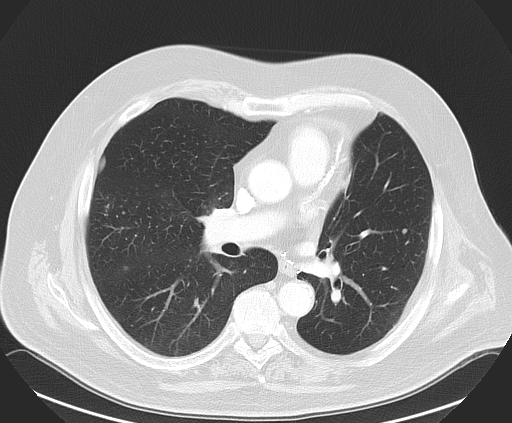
CT of the lungs, transverse slice through the mid lungs, lung window (level -550, width 1400 HU).
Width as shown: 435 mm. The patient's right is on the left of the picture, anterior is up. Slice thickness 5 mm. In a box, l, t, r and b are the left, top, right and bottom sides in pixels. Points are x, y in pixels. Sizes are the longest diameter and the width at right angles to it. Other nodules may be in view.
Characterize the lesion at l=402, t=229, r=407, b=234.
Lung nodule in the left mid zone, surrounded by aerated lung, about 6 mm.
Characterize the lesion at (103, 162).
Band-like opacity in the right mid zone, anterior, against the costal pleura, about 16 by 5 mm.
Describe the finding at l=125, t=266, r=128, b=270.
Lung nodule in the right mid lung, away from the chest wall, about 4 mm.